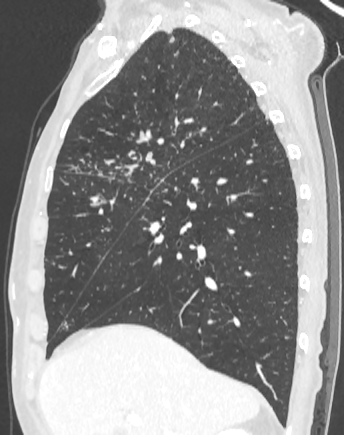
Thoracic CT, contrast-enhanced, sagittal reconstruction, lung window (level -600, width 1600 HU).
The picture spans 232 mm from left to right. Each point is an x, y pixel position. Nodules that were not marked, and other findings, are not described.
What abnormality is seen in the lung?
Nodule in the lung, about 4 mm.
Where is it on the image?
Position: (172, 39).